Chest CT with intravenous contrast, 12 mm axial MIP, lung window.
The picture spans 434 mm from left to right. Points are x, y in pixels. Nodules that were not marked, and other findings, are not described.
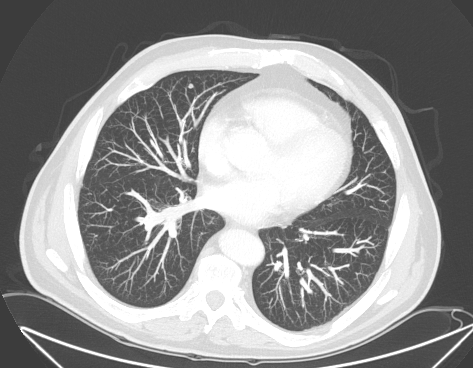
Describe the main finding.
Lung nodule in the lower zone of the right lung, anteriorly, about 0.6 x 0.5 cm.
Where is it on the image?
Location on the image: (191, 86).